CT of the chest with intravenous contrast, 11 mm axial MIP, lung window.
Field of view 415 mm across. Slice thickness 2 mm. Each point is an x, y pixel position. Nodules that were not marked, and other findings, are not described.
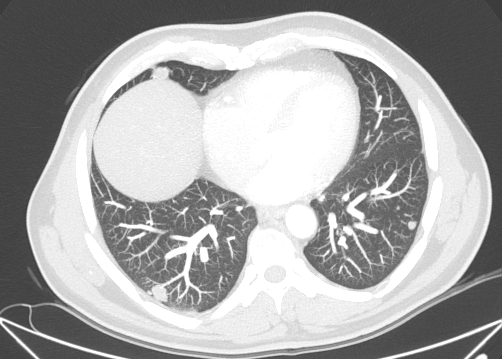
Four nodules are seen on this projection. (1) Solid lung nodule, 20 by 14 mm, in the right lower lobe, posteriorly, at (160, 293). (2) 16 by 13 mm solid lung nodule in the lower zone of the right lung, anteriorly, at (161, 74). (3) Lung nodule, 4 mm, in the left lower lung, at (398, 208). (4) Lung nodule, 8 mm, in the left lower zone, posteriorly, at (412, 225).